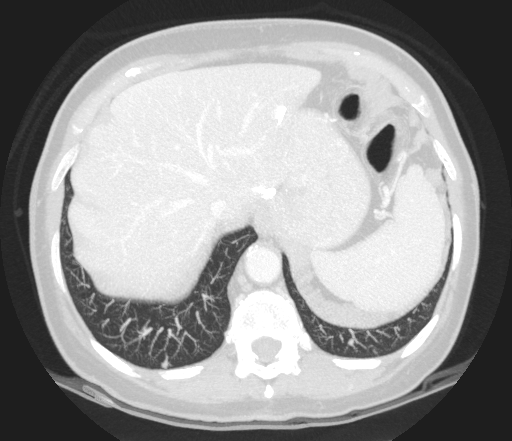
CT of the lungs, contrast-enhanced, 10 mm axial MIP, lung window (level -450, width 1500 HU).
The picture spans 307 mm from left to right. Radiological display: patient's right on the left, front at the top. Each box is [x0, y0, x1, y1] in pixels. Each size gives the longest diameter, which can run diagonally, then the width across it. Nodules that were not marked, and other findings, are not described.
On this image: Nodule in the right lower lobe, posterior, about 6 by 4 mm. Location on the image: [161, 360, 169, 368].
Impression: Nodule in the right lower lobe, 6 mm.